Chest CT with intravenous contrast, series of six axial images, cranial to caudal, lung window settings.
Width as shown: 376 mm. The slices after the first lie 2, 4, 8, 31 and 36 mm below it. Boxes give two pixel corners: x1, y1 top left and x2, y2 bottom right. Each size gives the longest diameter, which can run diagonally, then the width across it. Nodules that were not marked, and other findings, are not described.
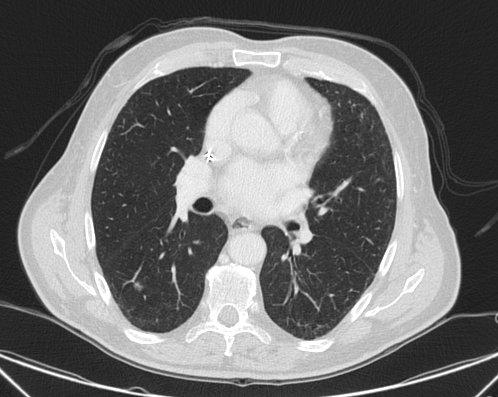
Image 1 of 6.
Solid pulmonary nodule in the right mid zone, posterior, about 0.7 x 0.6 cm. This slice passes near its upper edge. It lies within x1=135 y1=281 x2=143 y2=291.
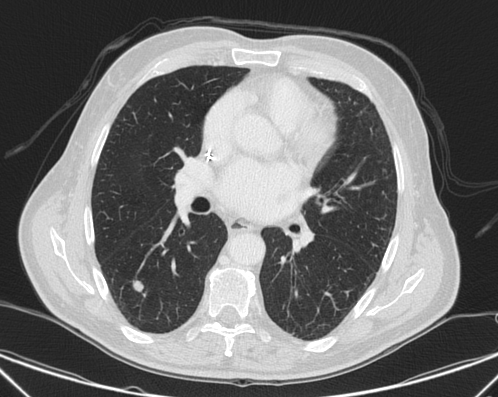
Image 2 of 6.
An ovoid solid pulmonary nodule is seen in the mid zone of the right lung, posterior, surrounded by aerated lung; it measures about 1.0 x 0.8 cm on this slice. It is dense throughout, with no ground-glass part. Location on the image: x1=133 y1=280 x2=143 y2=292.
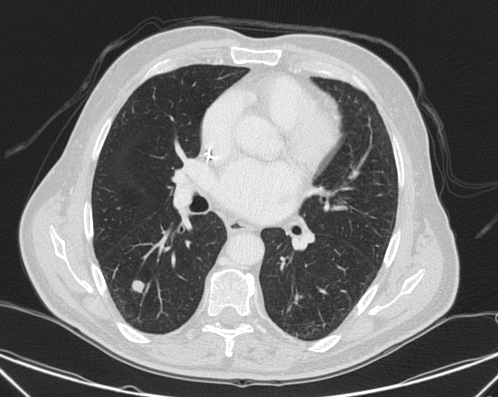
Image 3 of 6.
There is a solid pulmonary nodule in the mid zone of the right lung, posteriorly, away from the chest wall, measuring about 1.1 x 1.1 cm. Its bounding box is x1=132 y1=280 x2=145 y2=293.
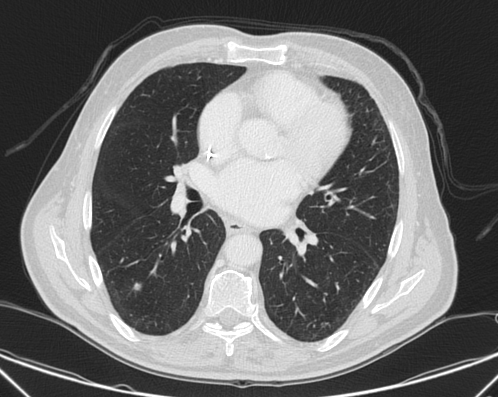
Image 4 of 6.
This slice shows a solid pulmonary nodule of about 0.7 x 0.6 cm in the mid zone of the right lung, posterior. It is larger on the slices above. It lies within x1=134 y1=283 x2=142 y2=291.
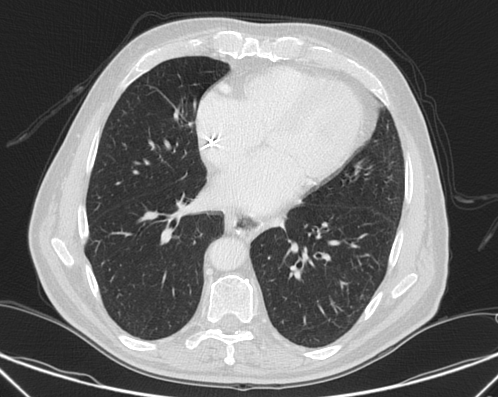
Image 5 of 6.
No nodule is marked on this slice.
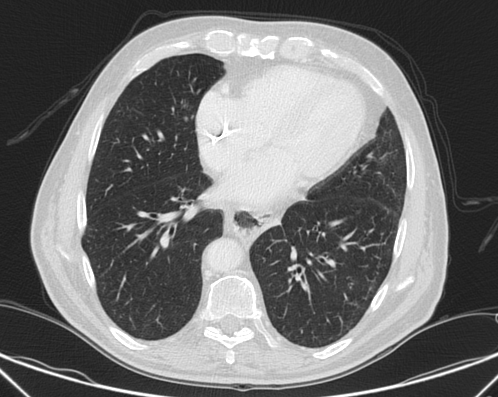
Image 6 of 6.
No nodule is recorded at this level.
IMPRESSION: Solid pulmonary nodule in the right mid zone. It is 1.1 x 1.1 cm at its widest and spans 10 mm craniocaudally.